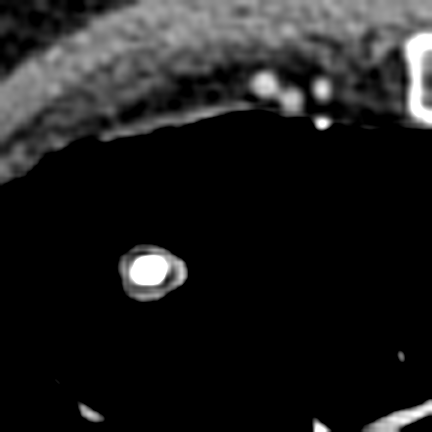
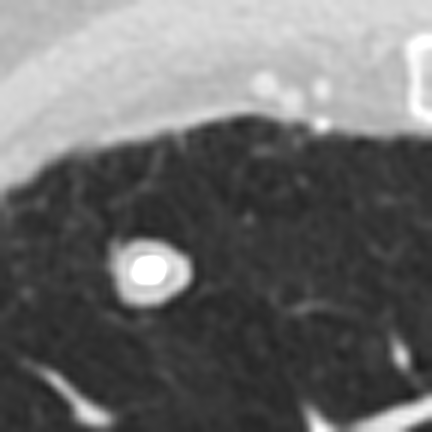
Thoracic CT, multiplanar views of a pulmonary nodule.
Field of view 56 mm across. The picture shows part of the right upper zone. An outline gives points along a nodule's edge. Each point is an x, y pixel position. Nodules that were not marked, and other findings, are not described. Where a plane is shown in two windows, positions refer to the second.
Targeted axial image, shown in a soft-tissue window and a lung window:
Pulmonary nodule in the right upper zone, about 12 x 11 mm. Its outline runs through 109,248 108,289 127,314 163,311 190,291 191,262 165,235 124,234.
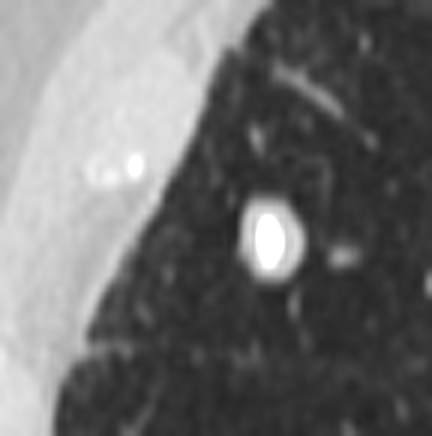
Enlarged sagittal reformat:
A pulmonary nodule is seen in the right upper zone; it measures about 12 x 10 mm on this plane. Its outline runs through 251,195 237,237 239,267 250,279 297,278 310,243 307,224 285,196.
Summary: Pulmonary nodule in the right upper zone. It is 12 x 11 mm at its widest and spans 12 mm craniocaudally.